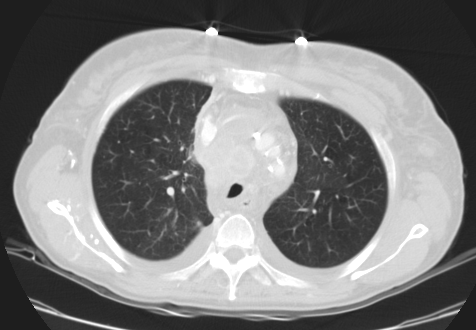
Thoracic CT with intravenous contrast, axial slice, lung window (level -450, width 1500 HU).
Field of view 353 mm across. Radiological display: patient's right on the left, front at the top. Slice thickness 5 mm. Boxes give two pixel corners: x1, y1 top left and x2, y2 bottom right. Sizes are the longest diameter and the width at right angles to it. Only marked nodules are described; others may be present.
A nodule is seen in the right lung, posterior; it measures about 6 mm on this slice. Its bounding box is x1=196 y1=221 x2=202 y2=227.